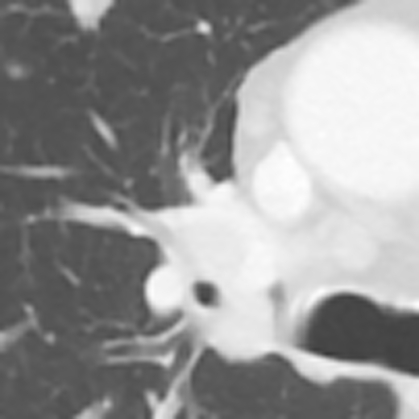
CT of the chest, targeted axial slice, lung window.
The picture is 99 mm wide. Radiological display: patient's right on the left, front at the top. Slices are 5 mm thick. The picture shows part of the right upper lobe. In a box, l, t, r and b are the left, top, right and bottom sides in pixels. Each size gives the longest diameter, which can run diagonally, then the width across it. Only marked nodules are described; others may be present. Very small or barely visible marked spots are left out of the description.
FINDINGS: At least two nodules are seen on this slice. (1) 5 by 3 mm nodule in the right lung, surrounded by aerated lung, within l=6, t=64, r=24, b=78. (2) 17 by 14 mm solid lesion in the right upper lobe, within l=174, t=216, r=240, b=273.
Summary: Multiple pulmonary nodules, up to 17 mm here.